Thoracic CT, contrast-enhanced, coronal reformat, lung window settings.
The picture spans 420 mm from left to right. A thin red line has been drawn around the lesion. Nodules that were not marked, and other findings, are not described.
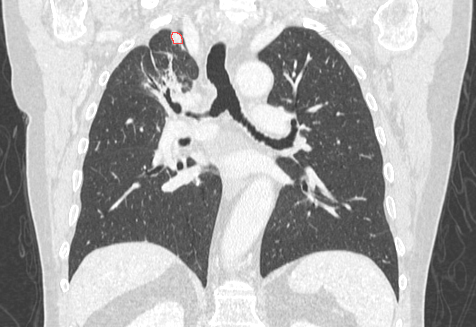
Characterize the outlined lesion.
An oval solid nodule is seen in the right upper lobe; it measures about 1.1 x 0.8 cm on this plane.
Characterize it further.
It is of uniform soft-tissue density and hides the vessels within it.